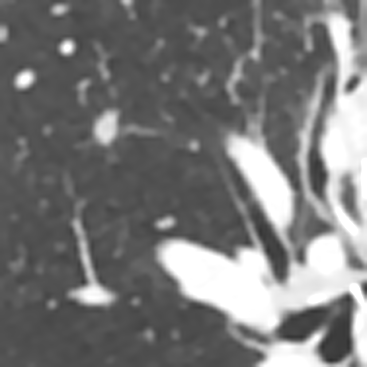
CT of the chest, targeted axial slice, lung window settings.
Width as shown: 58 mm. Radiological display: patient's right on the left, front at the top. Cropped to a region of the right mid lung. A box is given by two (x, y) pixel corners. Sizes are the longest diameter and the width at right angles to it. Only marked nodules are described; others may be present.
Nodule in the right mid zone, about 4 mm. It lies within (98, 117)-(116, 143).